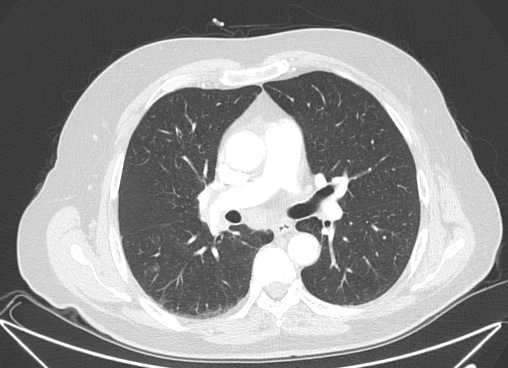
Chest CT with intravenous contrast, series of seven axial images, cranial to caudal, lung window (level -600, width 1500 HU).
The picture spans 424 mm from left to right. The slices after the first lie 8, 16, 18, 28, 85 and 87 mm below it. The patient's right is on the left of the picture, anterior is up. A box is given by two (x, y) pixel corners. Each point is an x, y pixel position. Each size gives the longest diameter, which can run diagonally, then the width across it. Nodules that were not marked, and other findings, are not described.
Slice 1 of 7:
This slice shows a solid nodule of about 4 mm in the mid zone of the right lung, posteriorly. This slice passes near its upper edge. Location on the image: (155, 269).
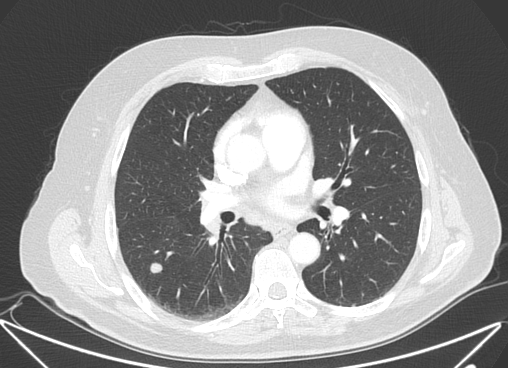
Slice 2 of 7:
A round solid nodule is seen in the right mid lung, posterior; it measures about 10 by 9 mm on this slice. It is of uniform soft-tissue density and hides the vessels within it. Location on the image: (151, 263)-(162, 273).
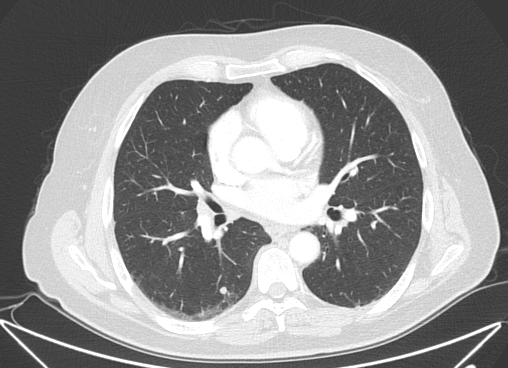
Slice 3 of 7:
Solid nodule in the mid zone of the right lung, posteriorly, away from the chest wall, about 6 mm. Location on the image: (220, 287)-(226, 293).
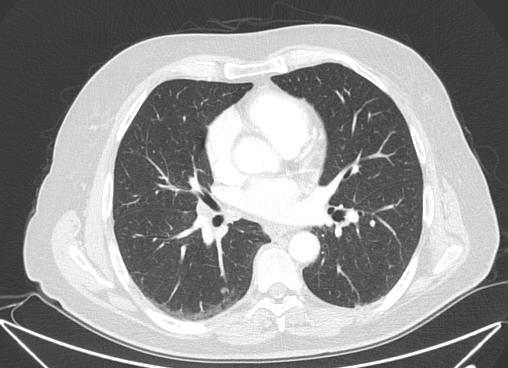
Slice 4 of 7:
Solid nodule in the mid zone of the right lung, posterior, about 5 mm. It lies at (224, 290).
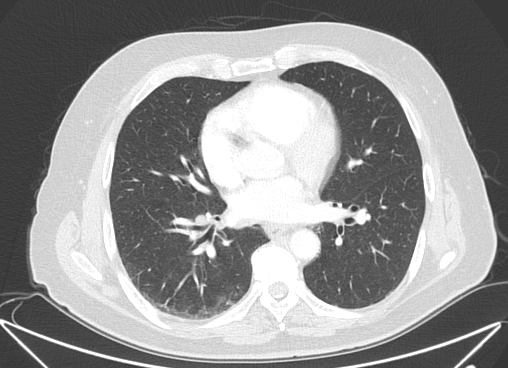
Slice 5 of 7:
No nodule is marked on this slice.
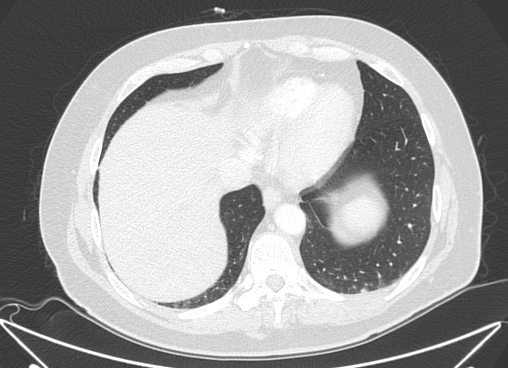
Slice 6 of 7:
This slice shows a solid nodule of about 6 by 4 mm in the left lower lobe, posterior. Its bounding box is (360, 289)-(366, 292).
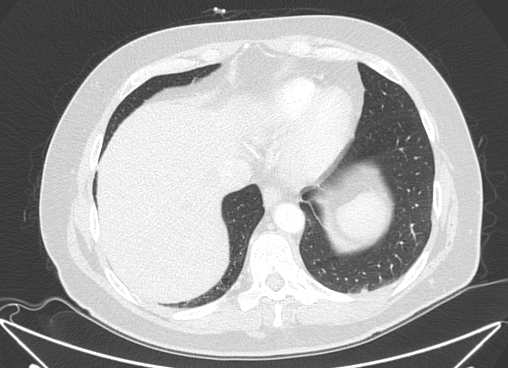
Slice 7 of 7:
There is a solid nodule in the left lower lobe, posterior, abutting the pleura, measuring about 6 by 4 mm. It lies within (361, 288)-(368, 292).
Impression: These slices show three nodules in both lungs.